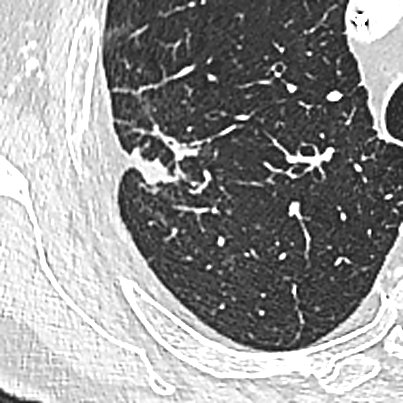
CT of the lungs, series of six enlarged axial images, cranial to caudal, lung window settings.
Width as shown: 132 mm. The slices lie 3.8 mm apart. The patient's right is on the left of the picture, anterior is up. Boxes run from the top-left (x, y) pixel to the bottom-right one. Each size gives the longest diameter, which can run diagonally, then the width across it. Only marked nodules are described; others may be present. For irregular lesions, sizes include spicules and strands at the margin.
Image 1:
This slice shows a solid mass of about 2.0 x 1.0 cm in the lung. This slice passes near its upper edge. Position: (131, 148) to (183, 183).
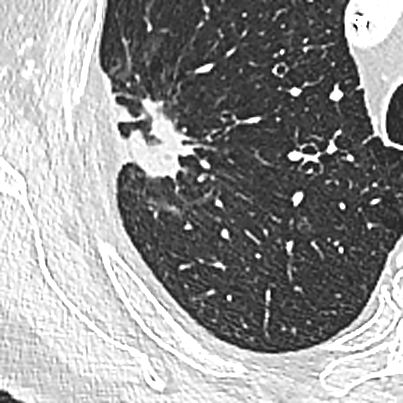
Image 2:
The mass measures about 3.0 x 2.2 cm here. It is larger on the slices below. Location on the image: (120, 99) to (187, 181).
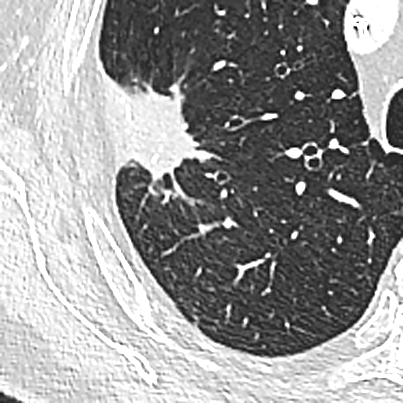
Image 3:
It measures about 4.1 x 3.3 cm on this slice. Location on the image: (103, 75) to (200, 183).
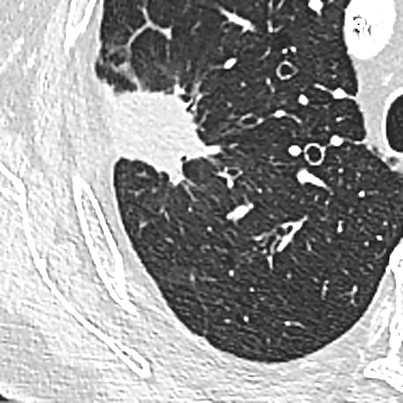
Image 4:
At this level it is about 4.1 x 2.9 cm. Its bounding box is (103, 84) to (205, 183).
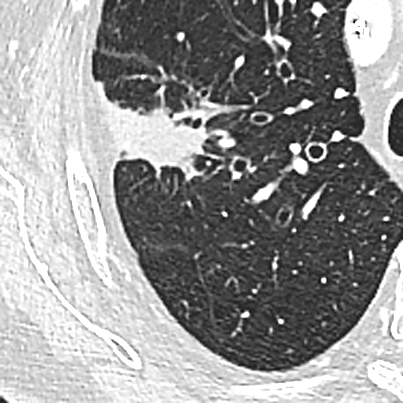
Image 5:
About 4.5 x 2.7 cm here. Location on the image: (97, 81) to (208, 181).
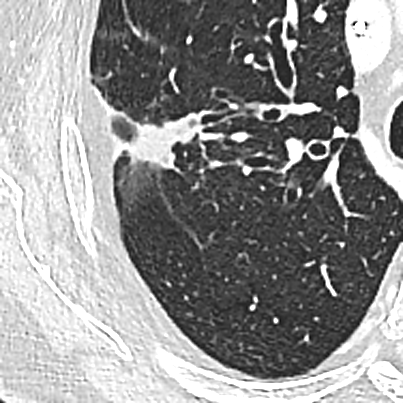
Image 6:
It measures about 2.7 x 1.9 cm on this slice. This slice passes near its lower edge. Position: (126, 116) to (203, 168).
Impression: Solid mass in the lung. It has a volume of about 11 mL and a craniocaudal extent of 25 mm.